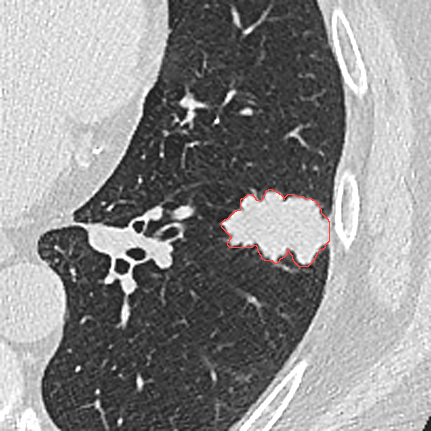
Chest CT, targeted axial slice, lung window (level -500, width 1500 HU).
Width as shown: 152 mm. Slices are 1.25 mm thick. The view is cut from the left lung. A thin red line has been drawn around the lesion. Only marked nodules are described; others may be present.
FINDINGS: There is a solid mass in the left lung, measuring about 3.7 x 2.4 cm. It is of uniform soft-tissue density and hides the vessels within it.
Impression: Solid mass in the left lung, 3.7 cm. A lung mass over 3 cm is treated as cancer until proven otherwise and usually needs PET/CT and tissue sampling.